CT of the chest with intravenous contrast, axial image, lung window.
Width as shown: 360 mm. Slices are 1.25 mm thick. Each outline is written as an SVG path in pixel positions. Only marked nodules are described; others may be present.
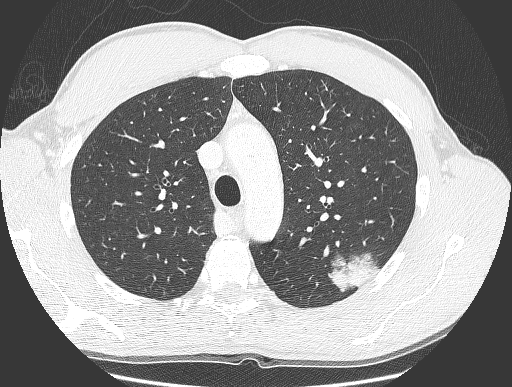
Description: There is a lung mass in the left upper lung, posteriorly, measuring about 37 by 26 mm. Its outline runs through M370 251L354 254L349 258L337 256L333 260V268L329 271V276L341 292L350 288H359L380 270L379 262Z.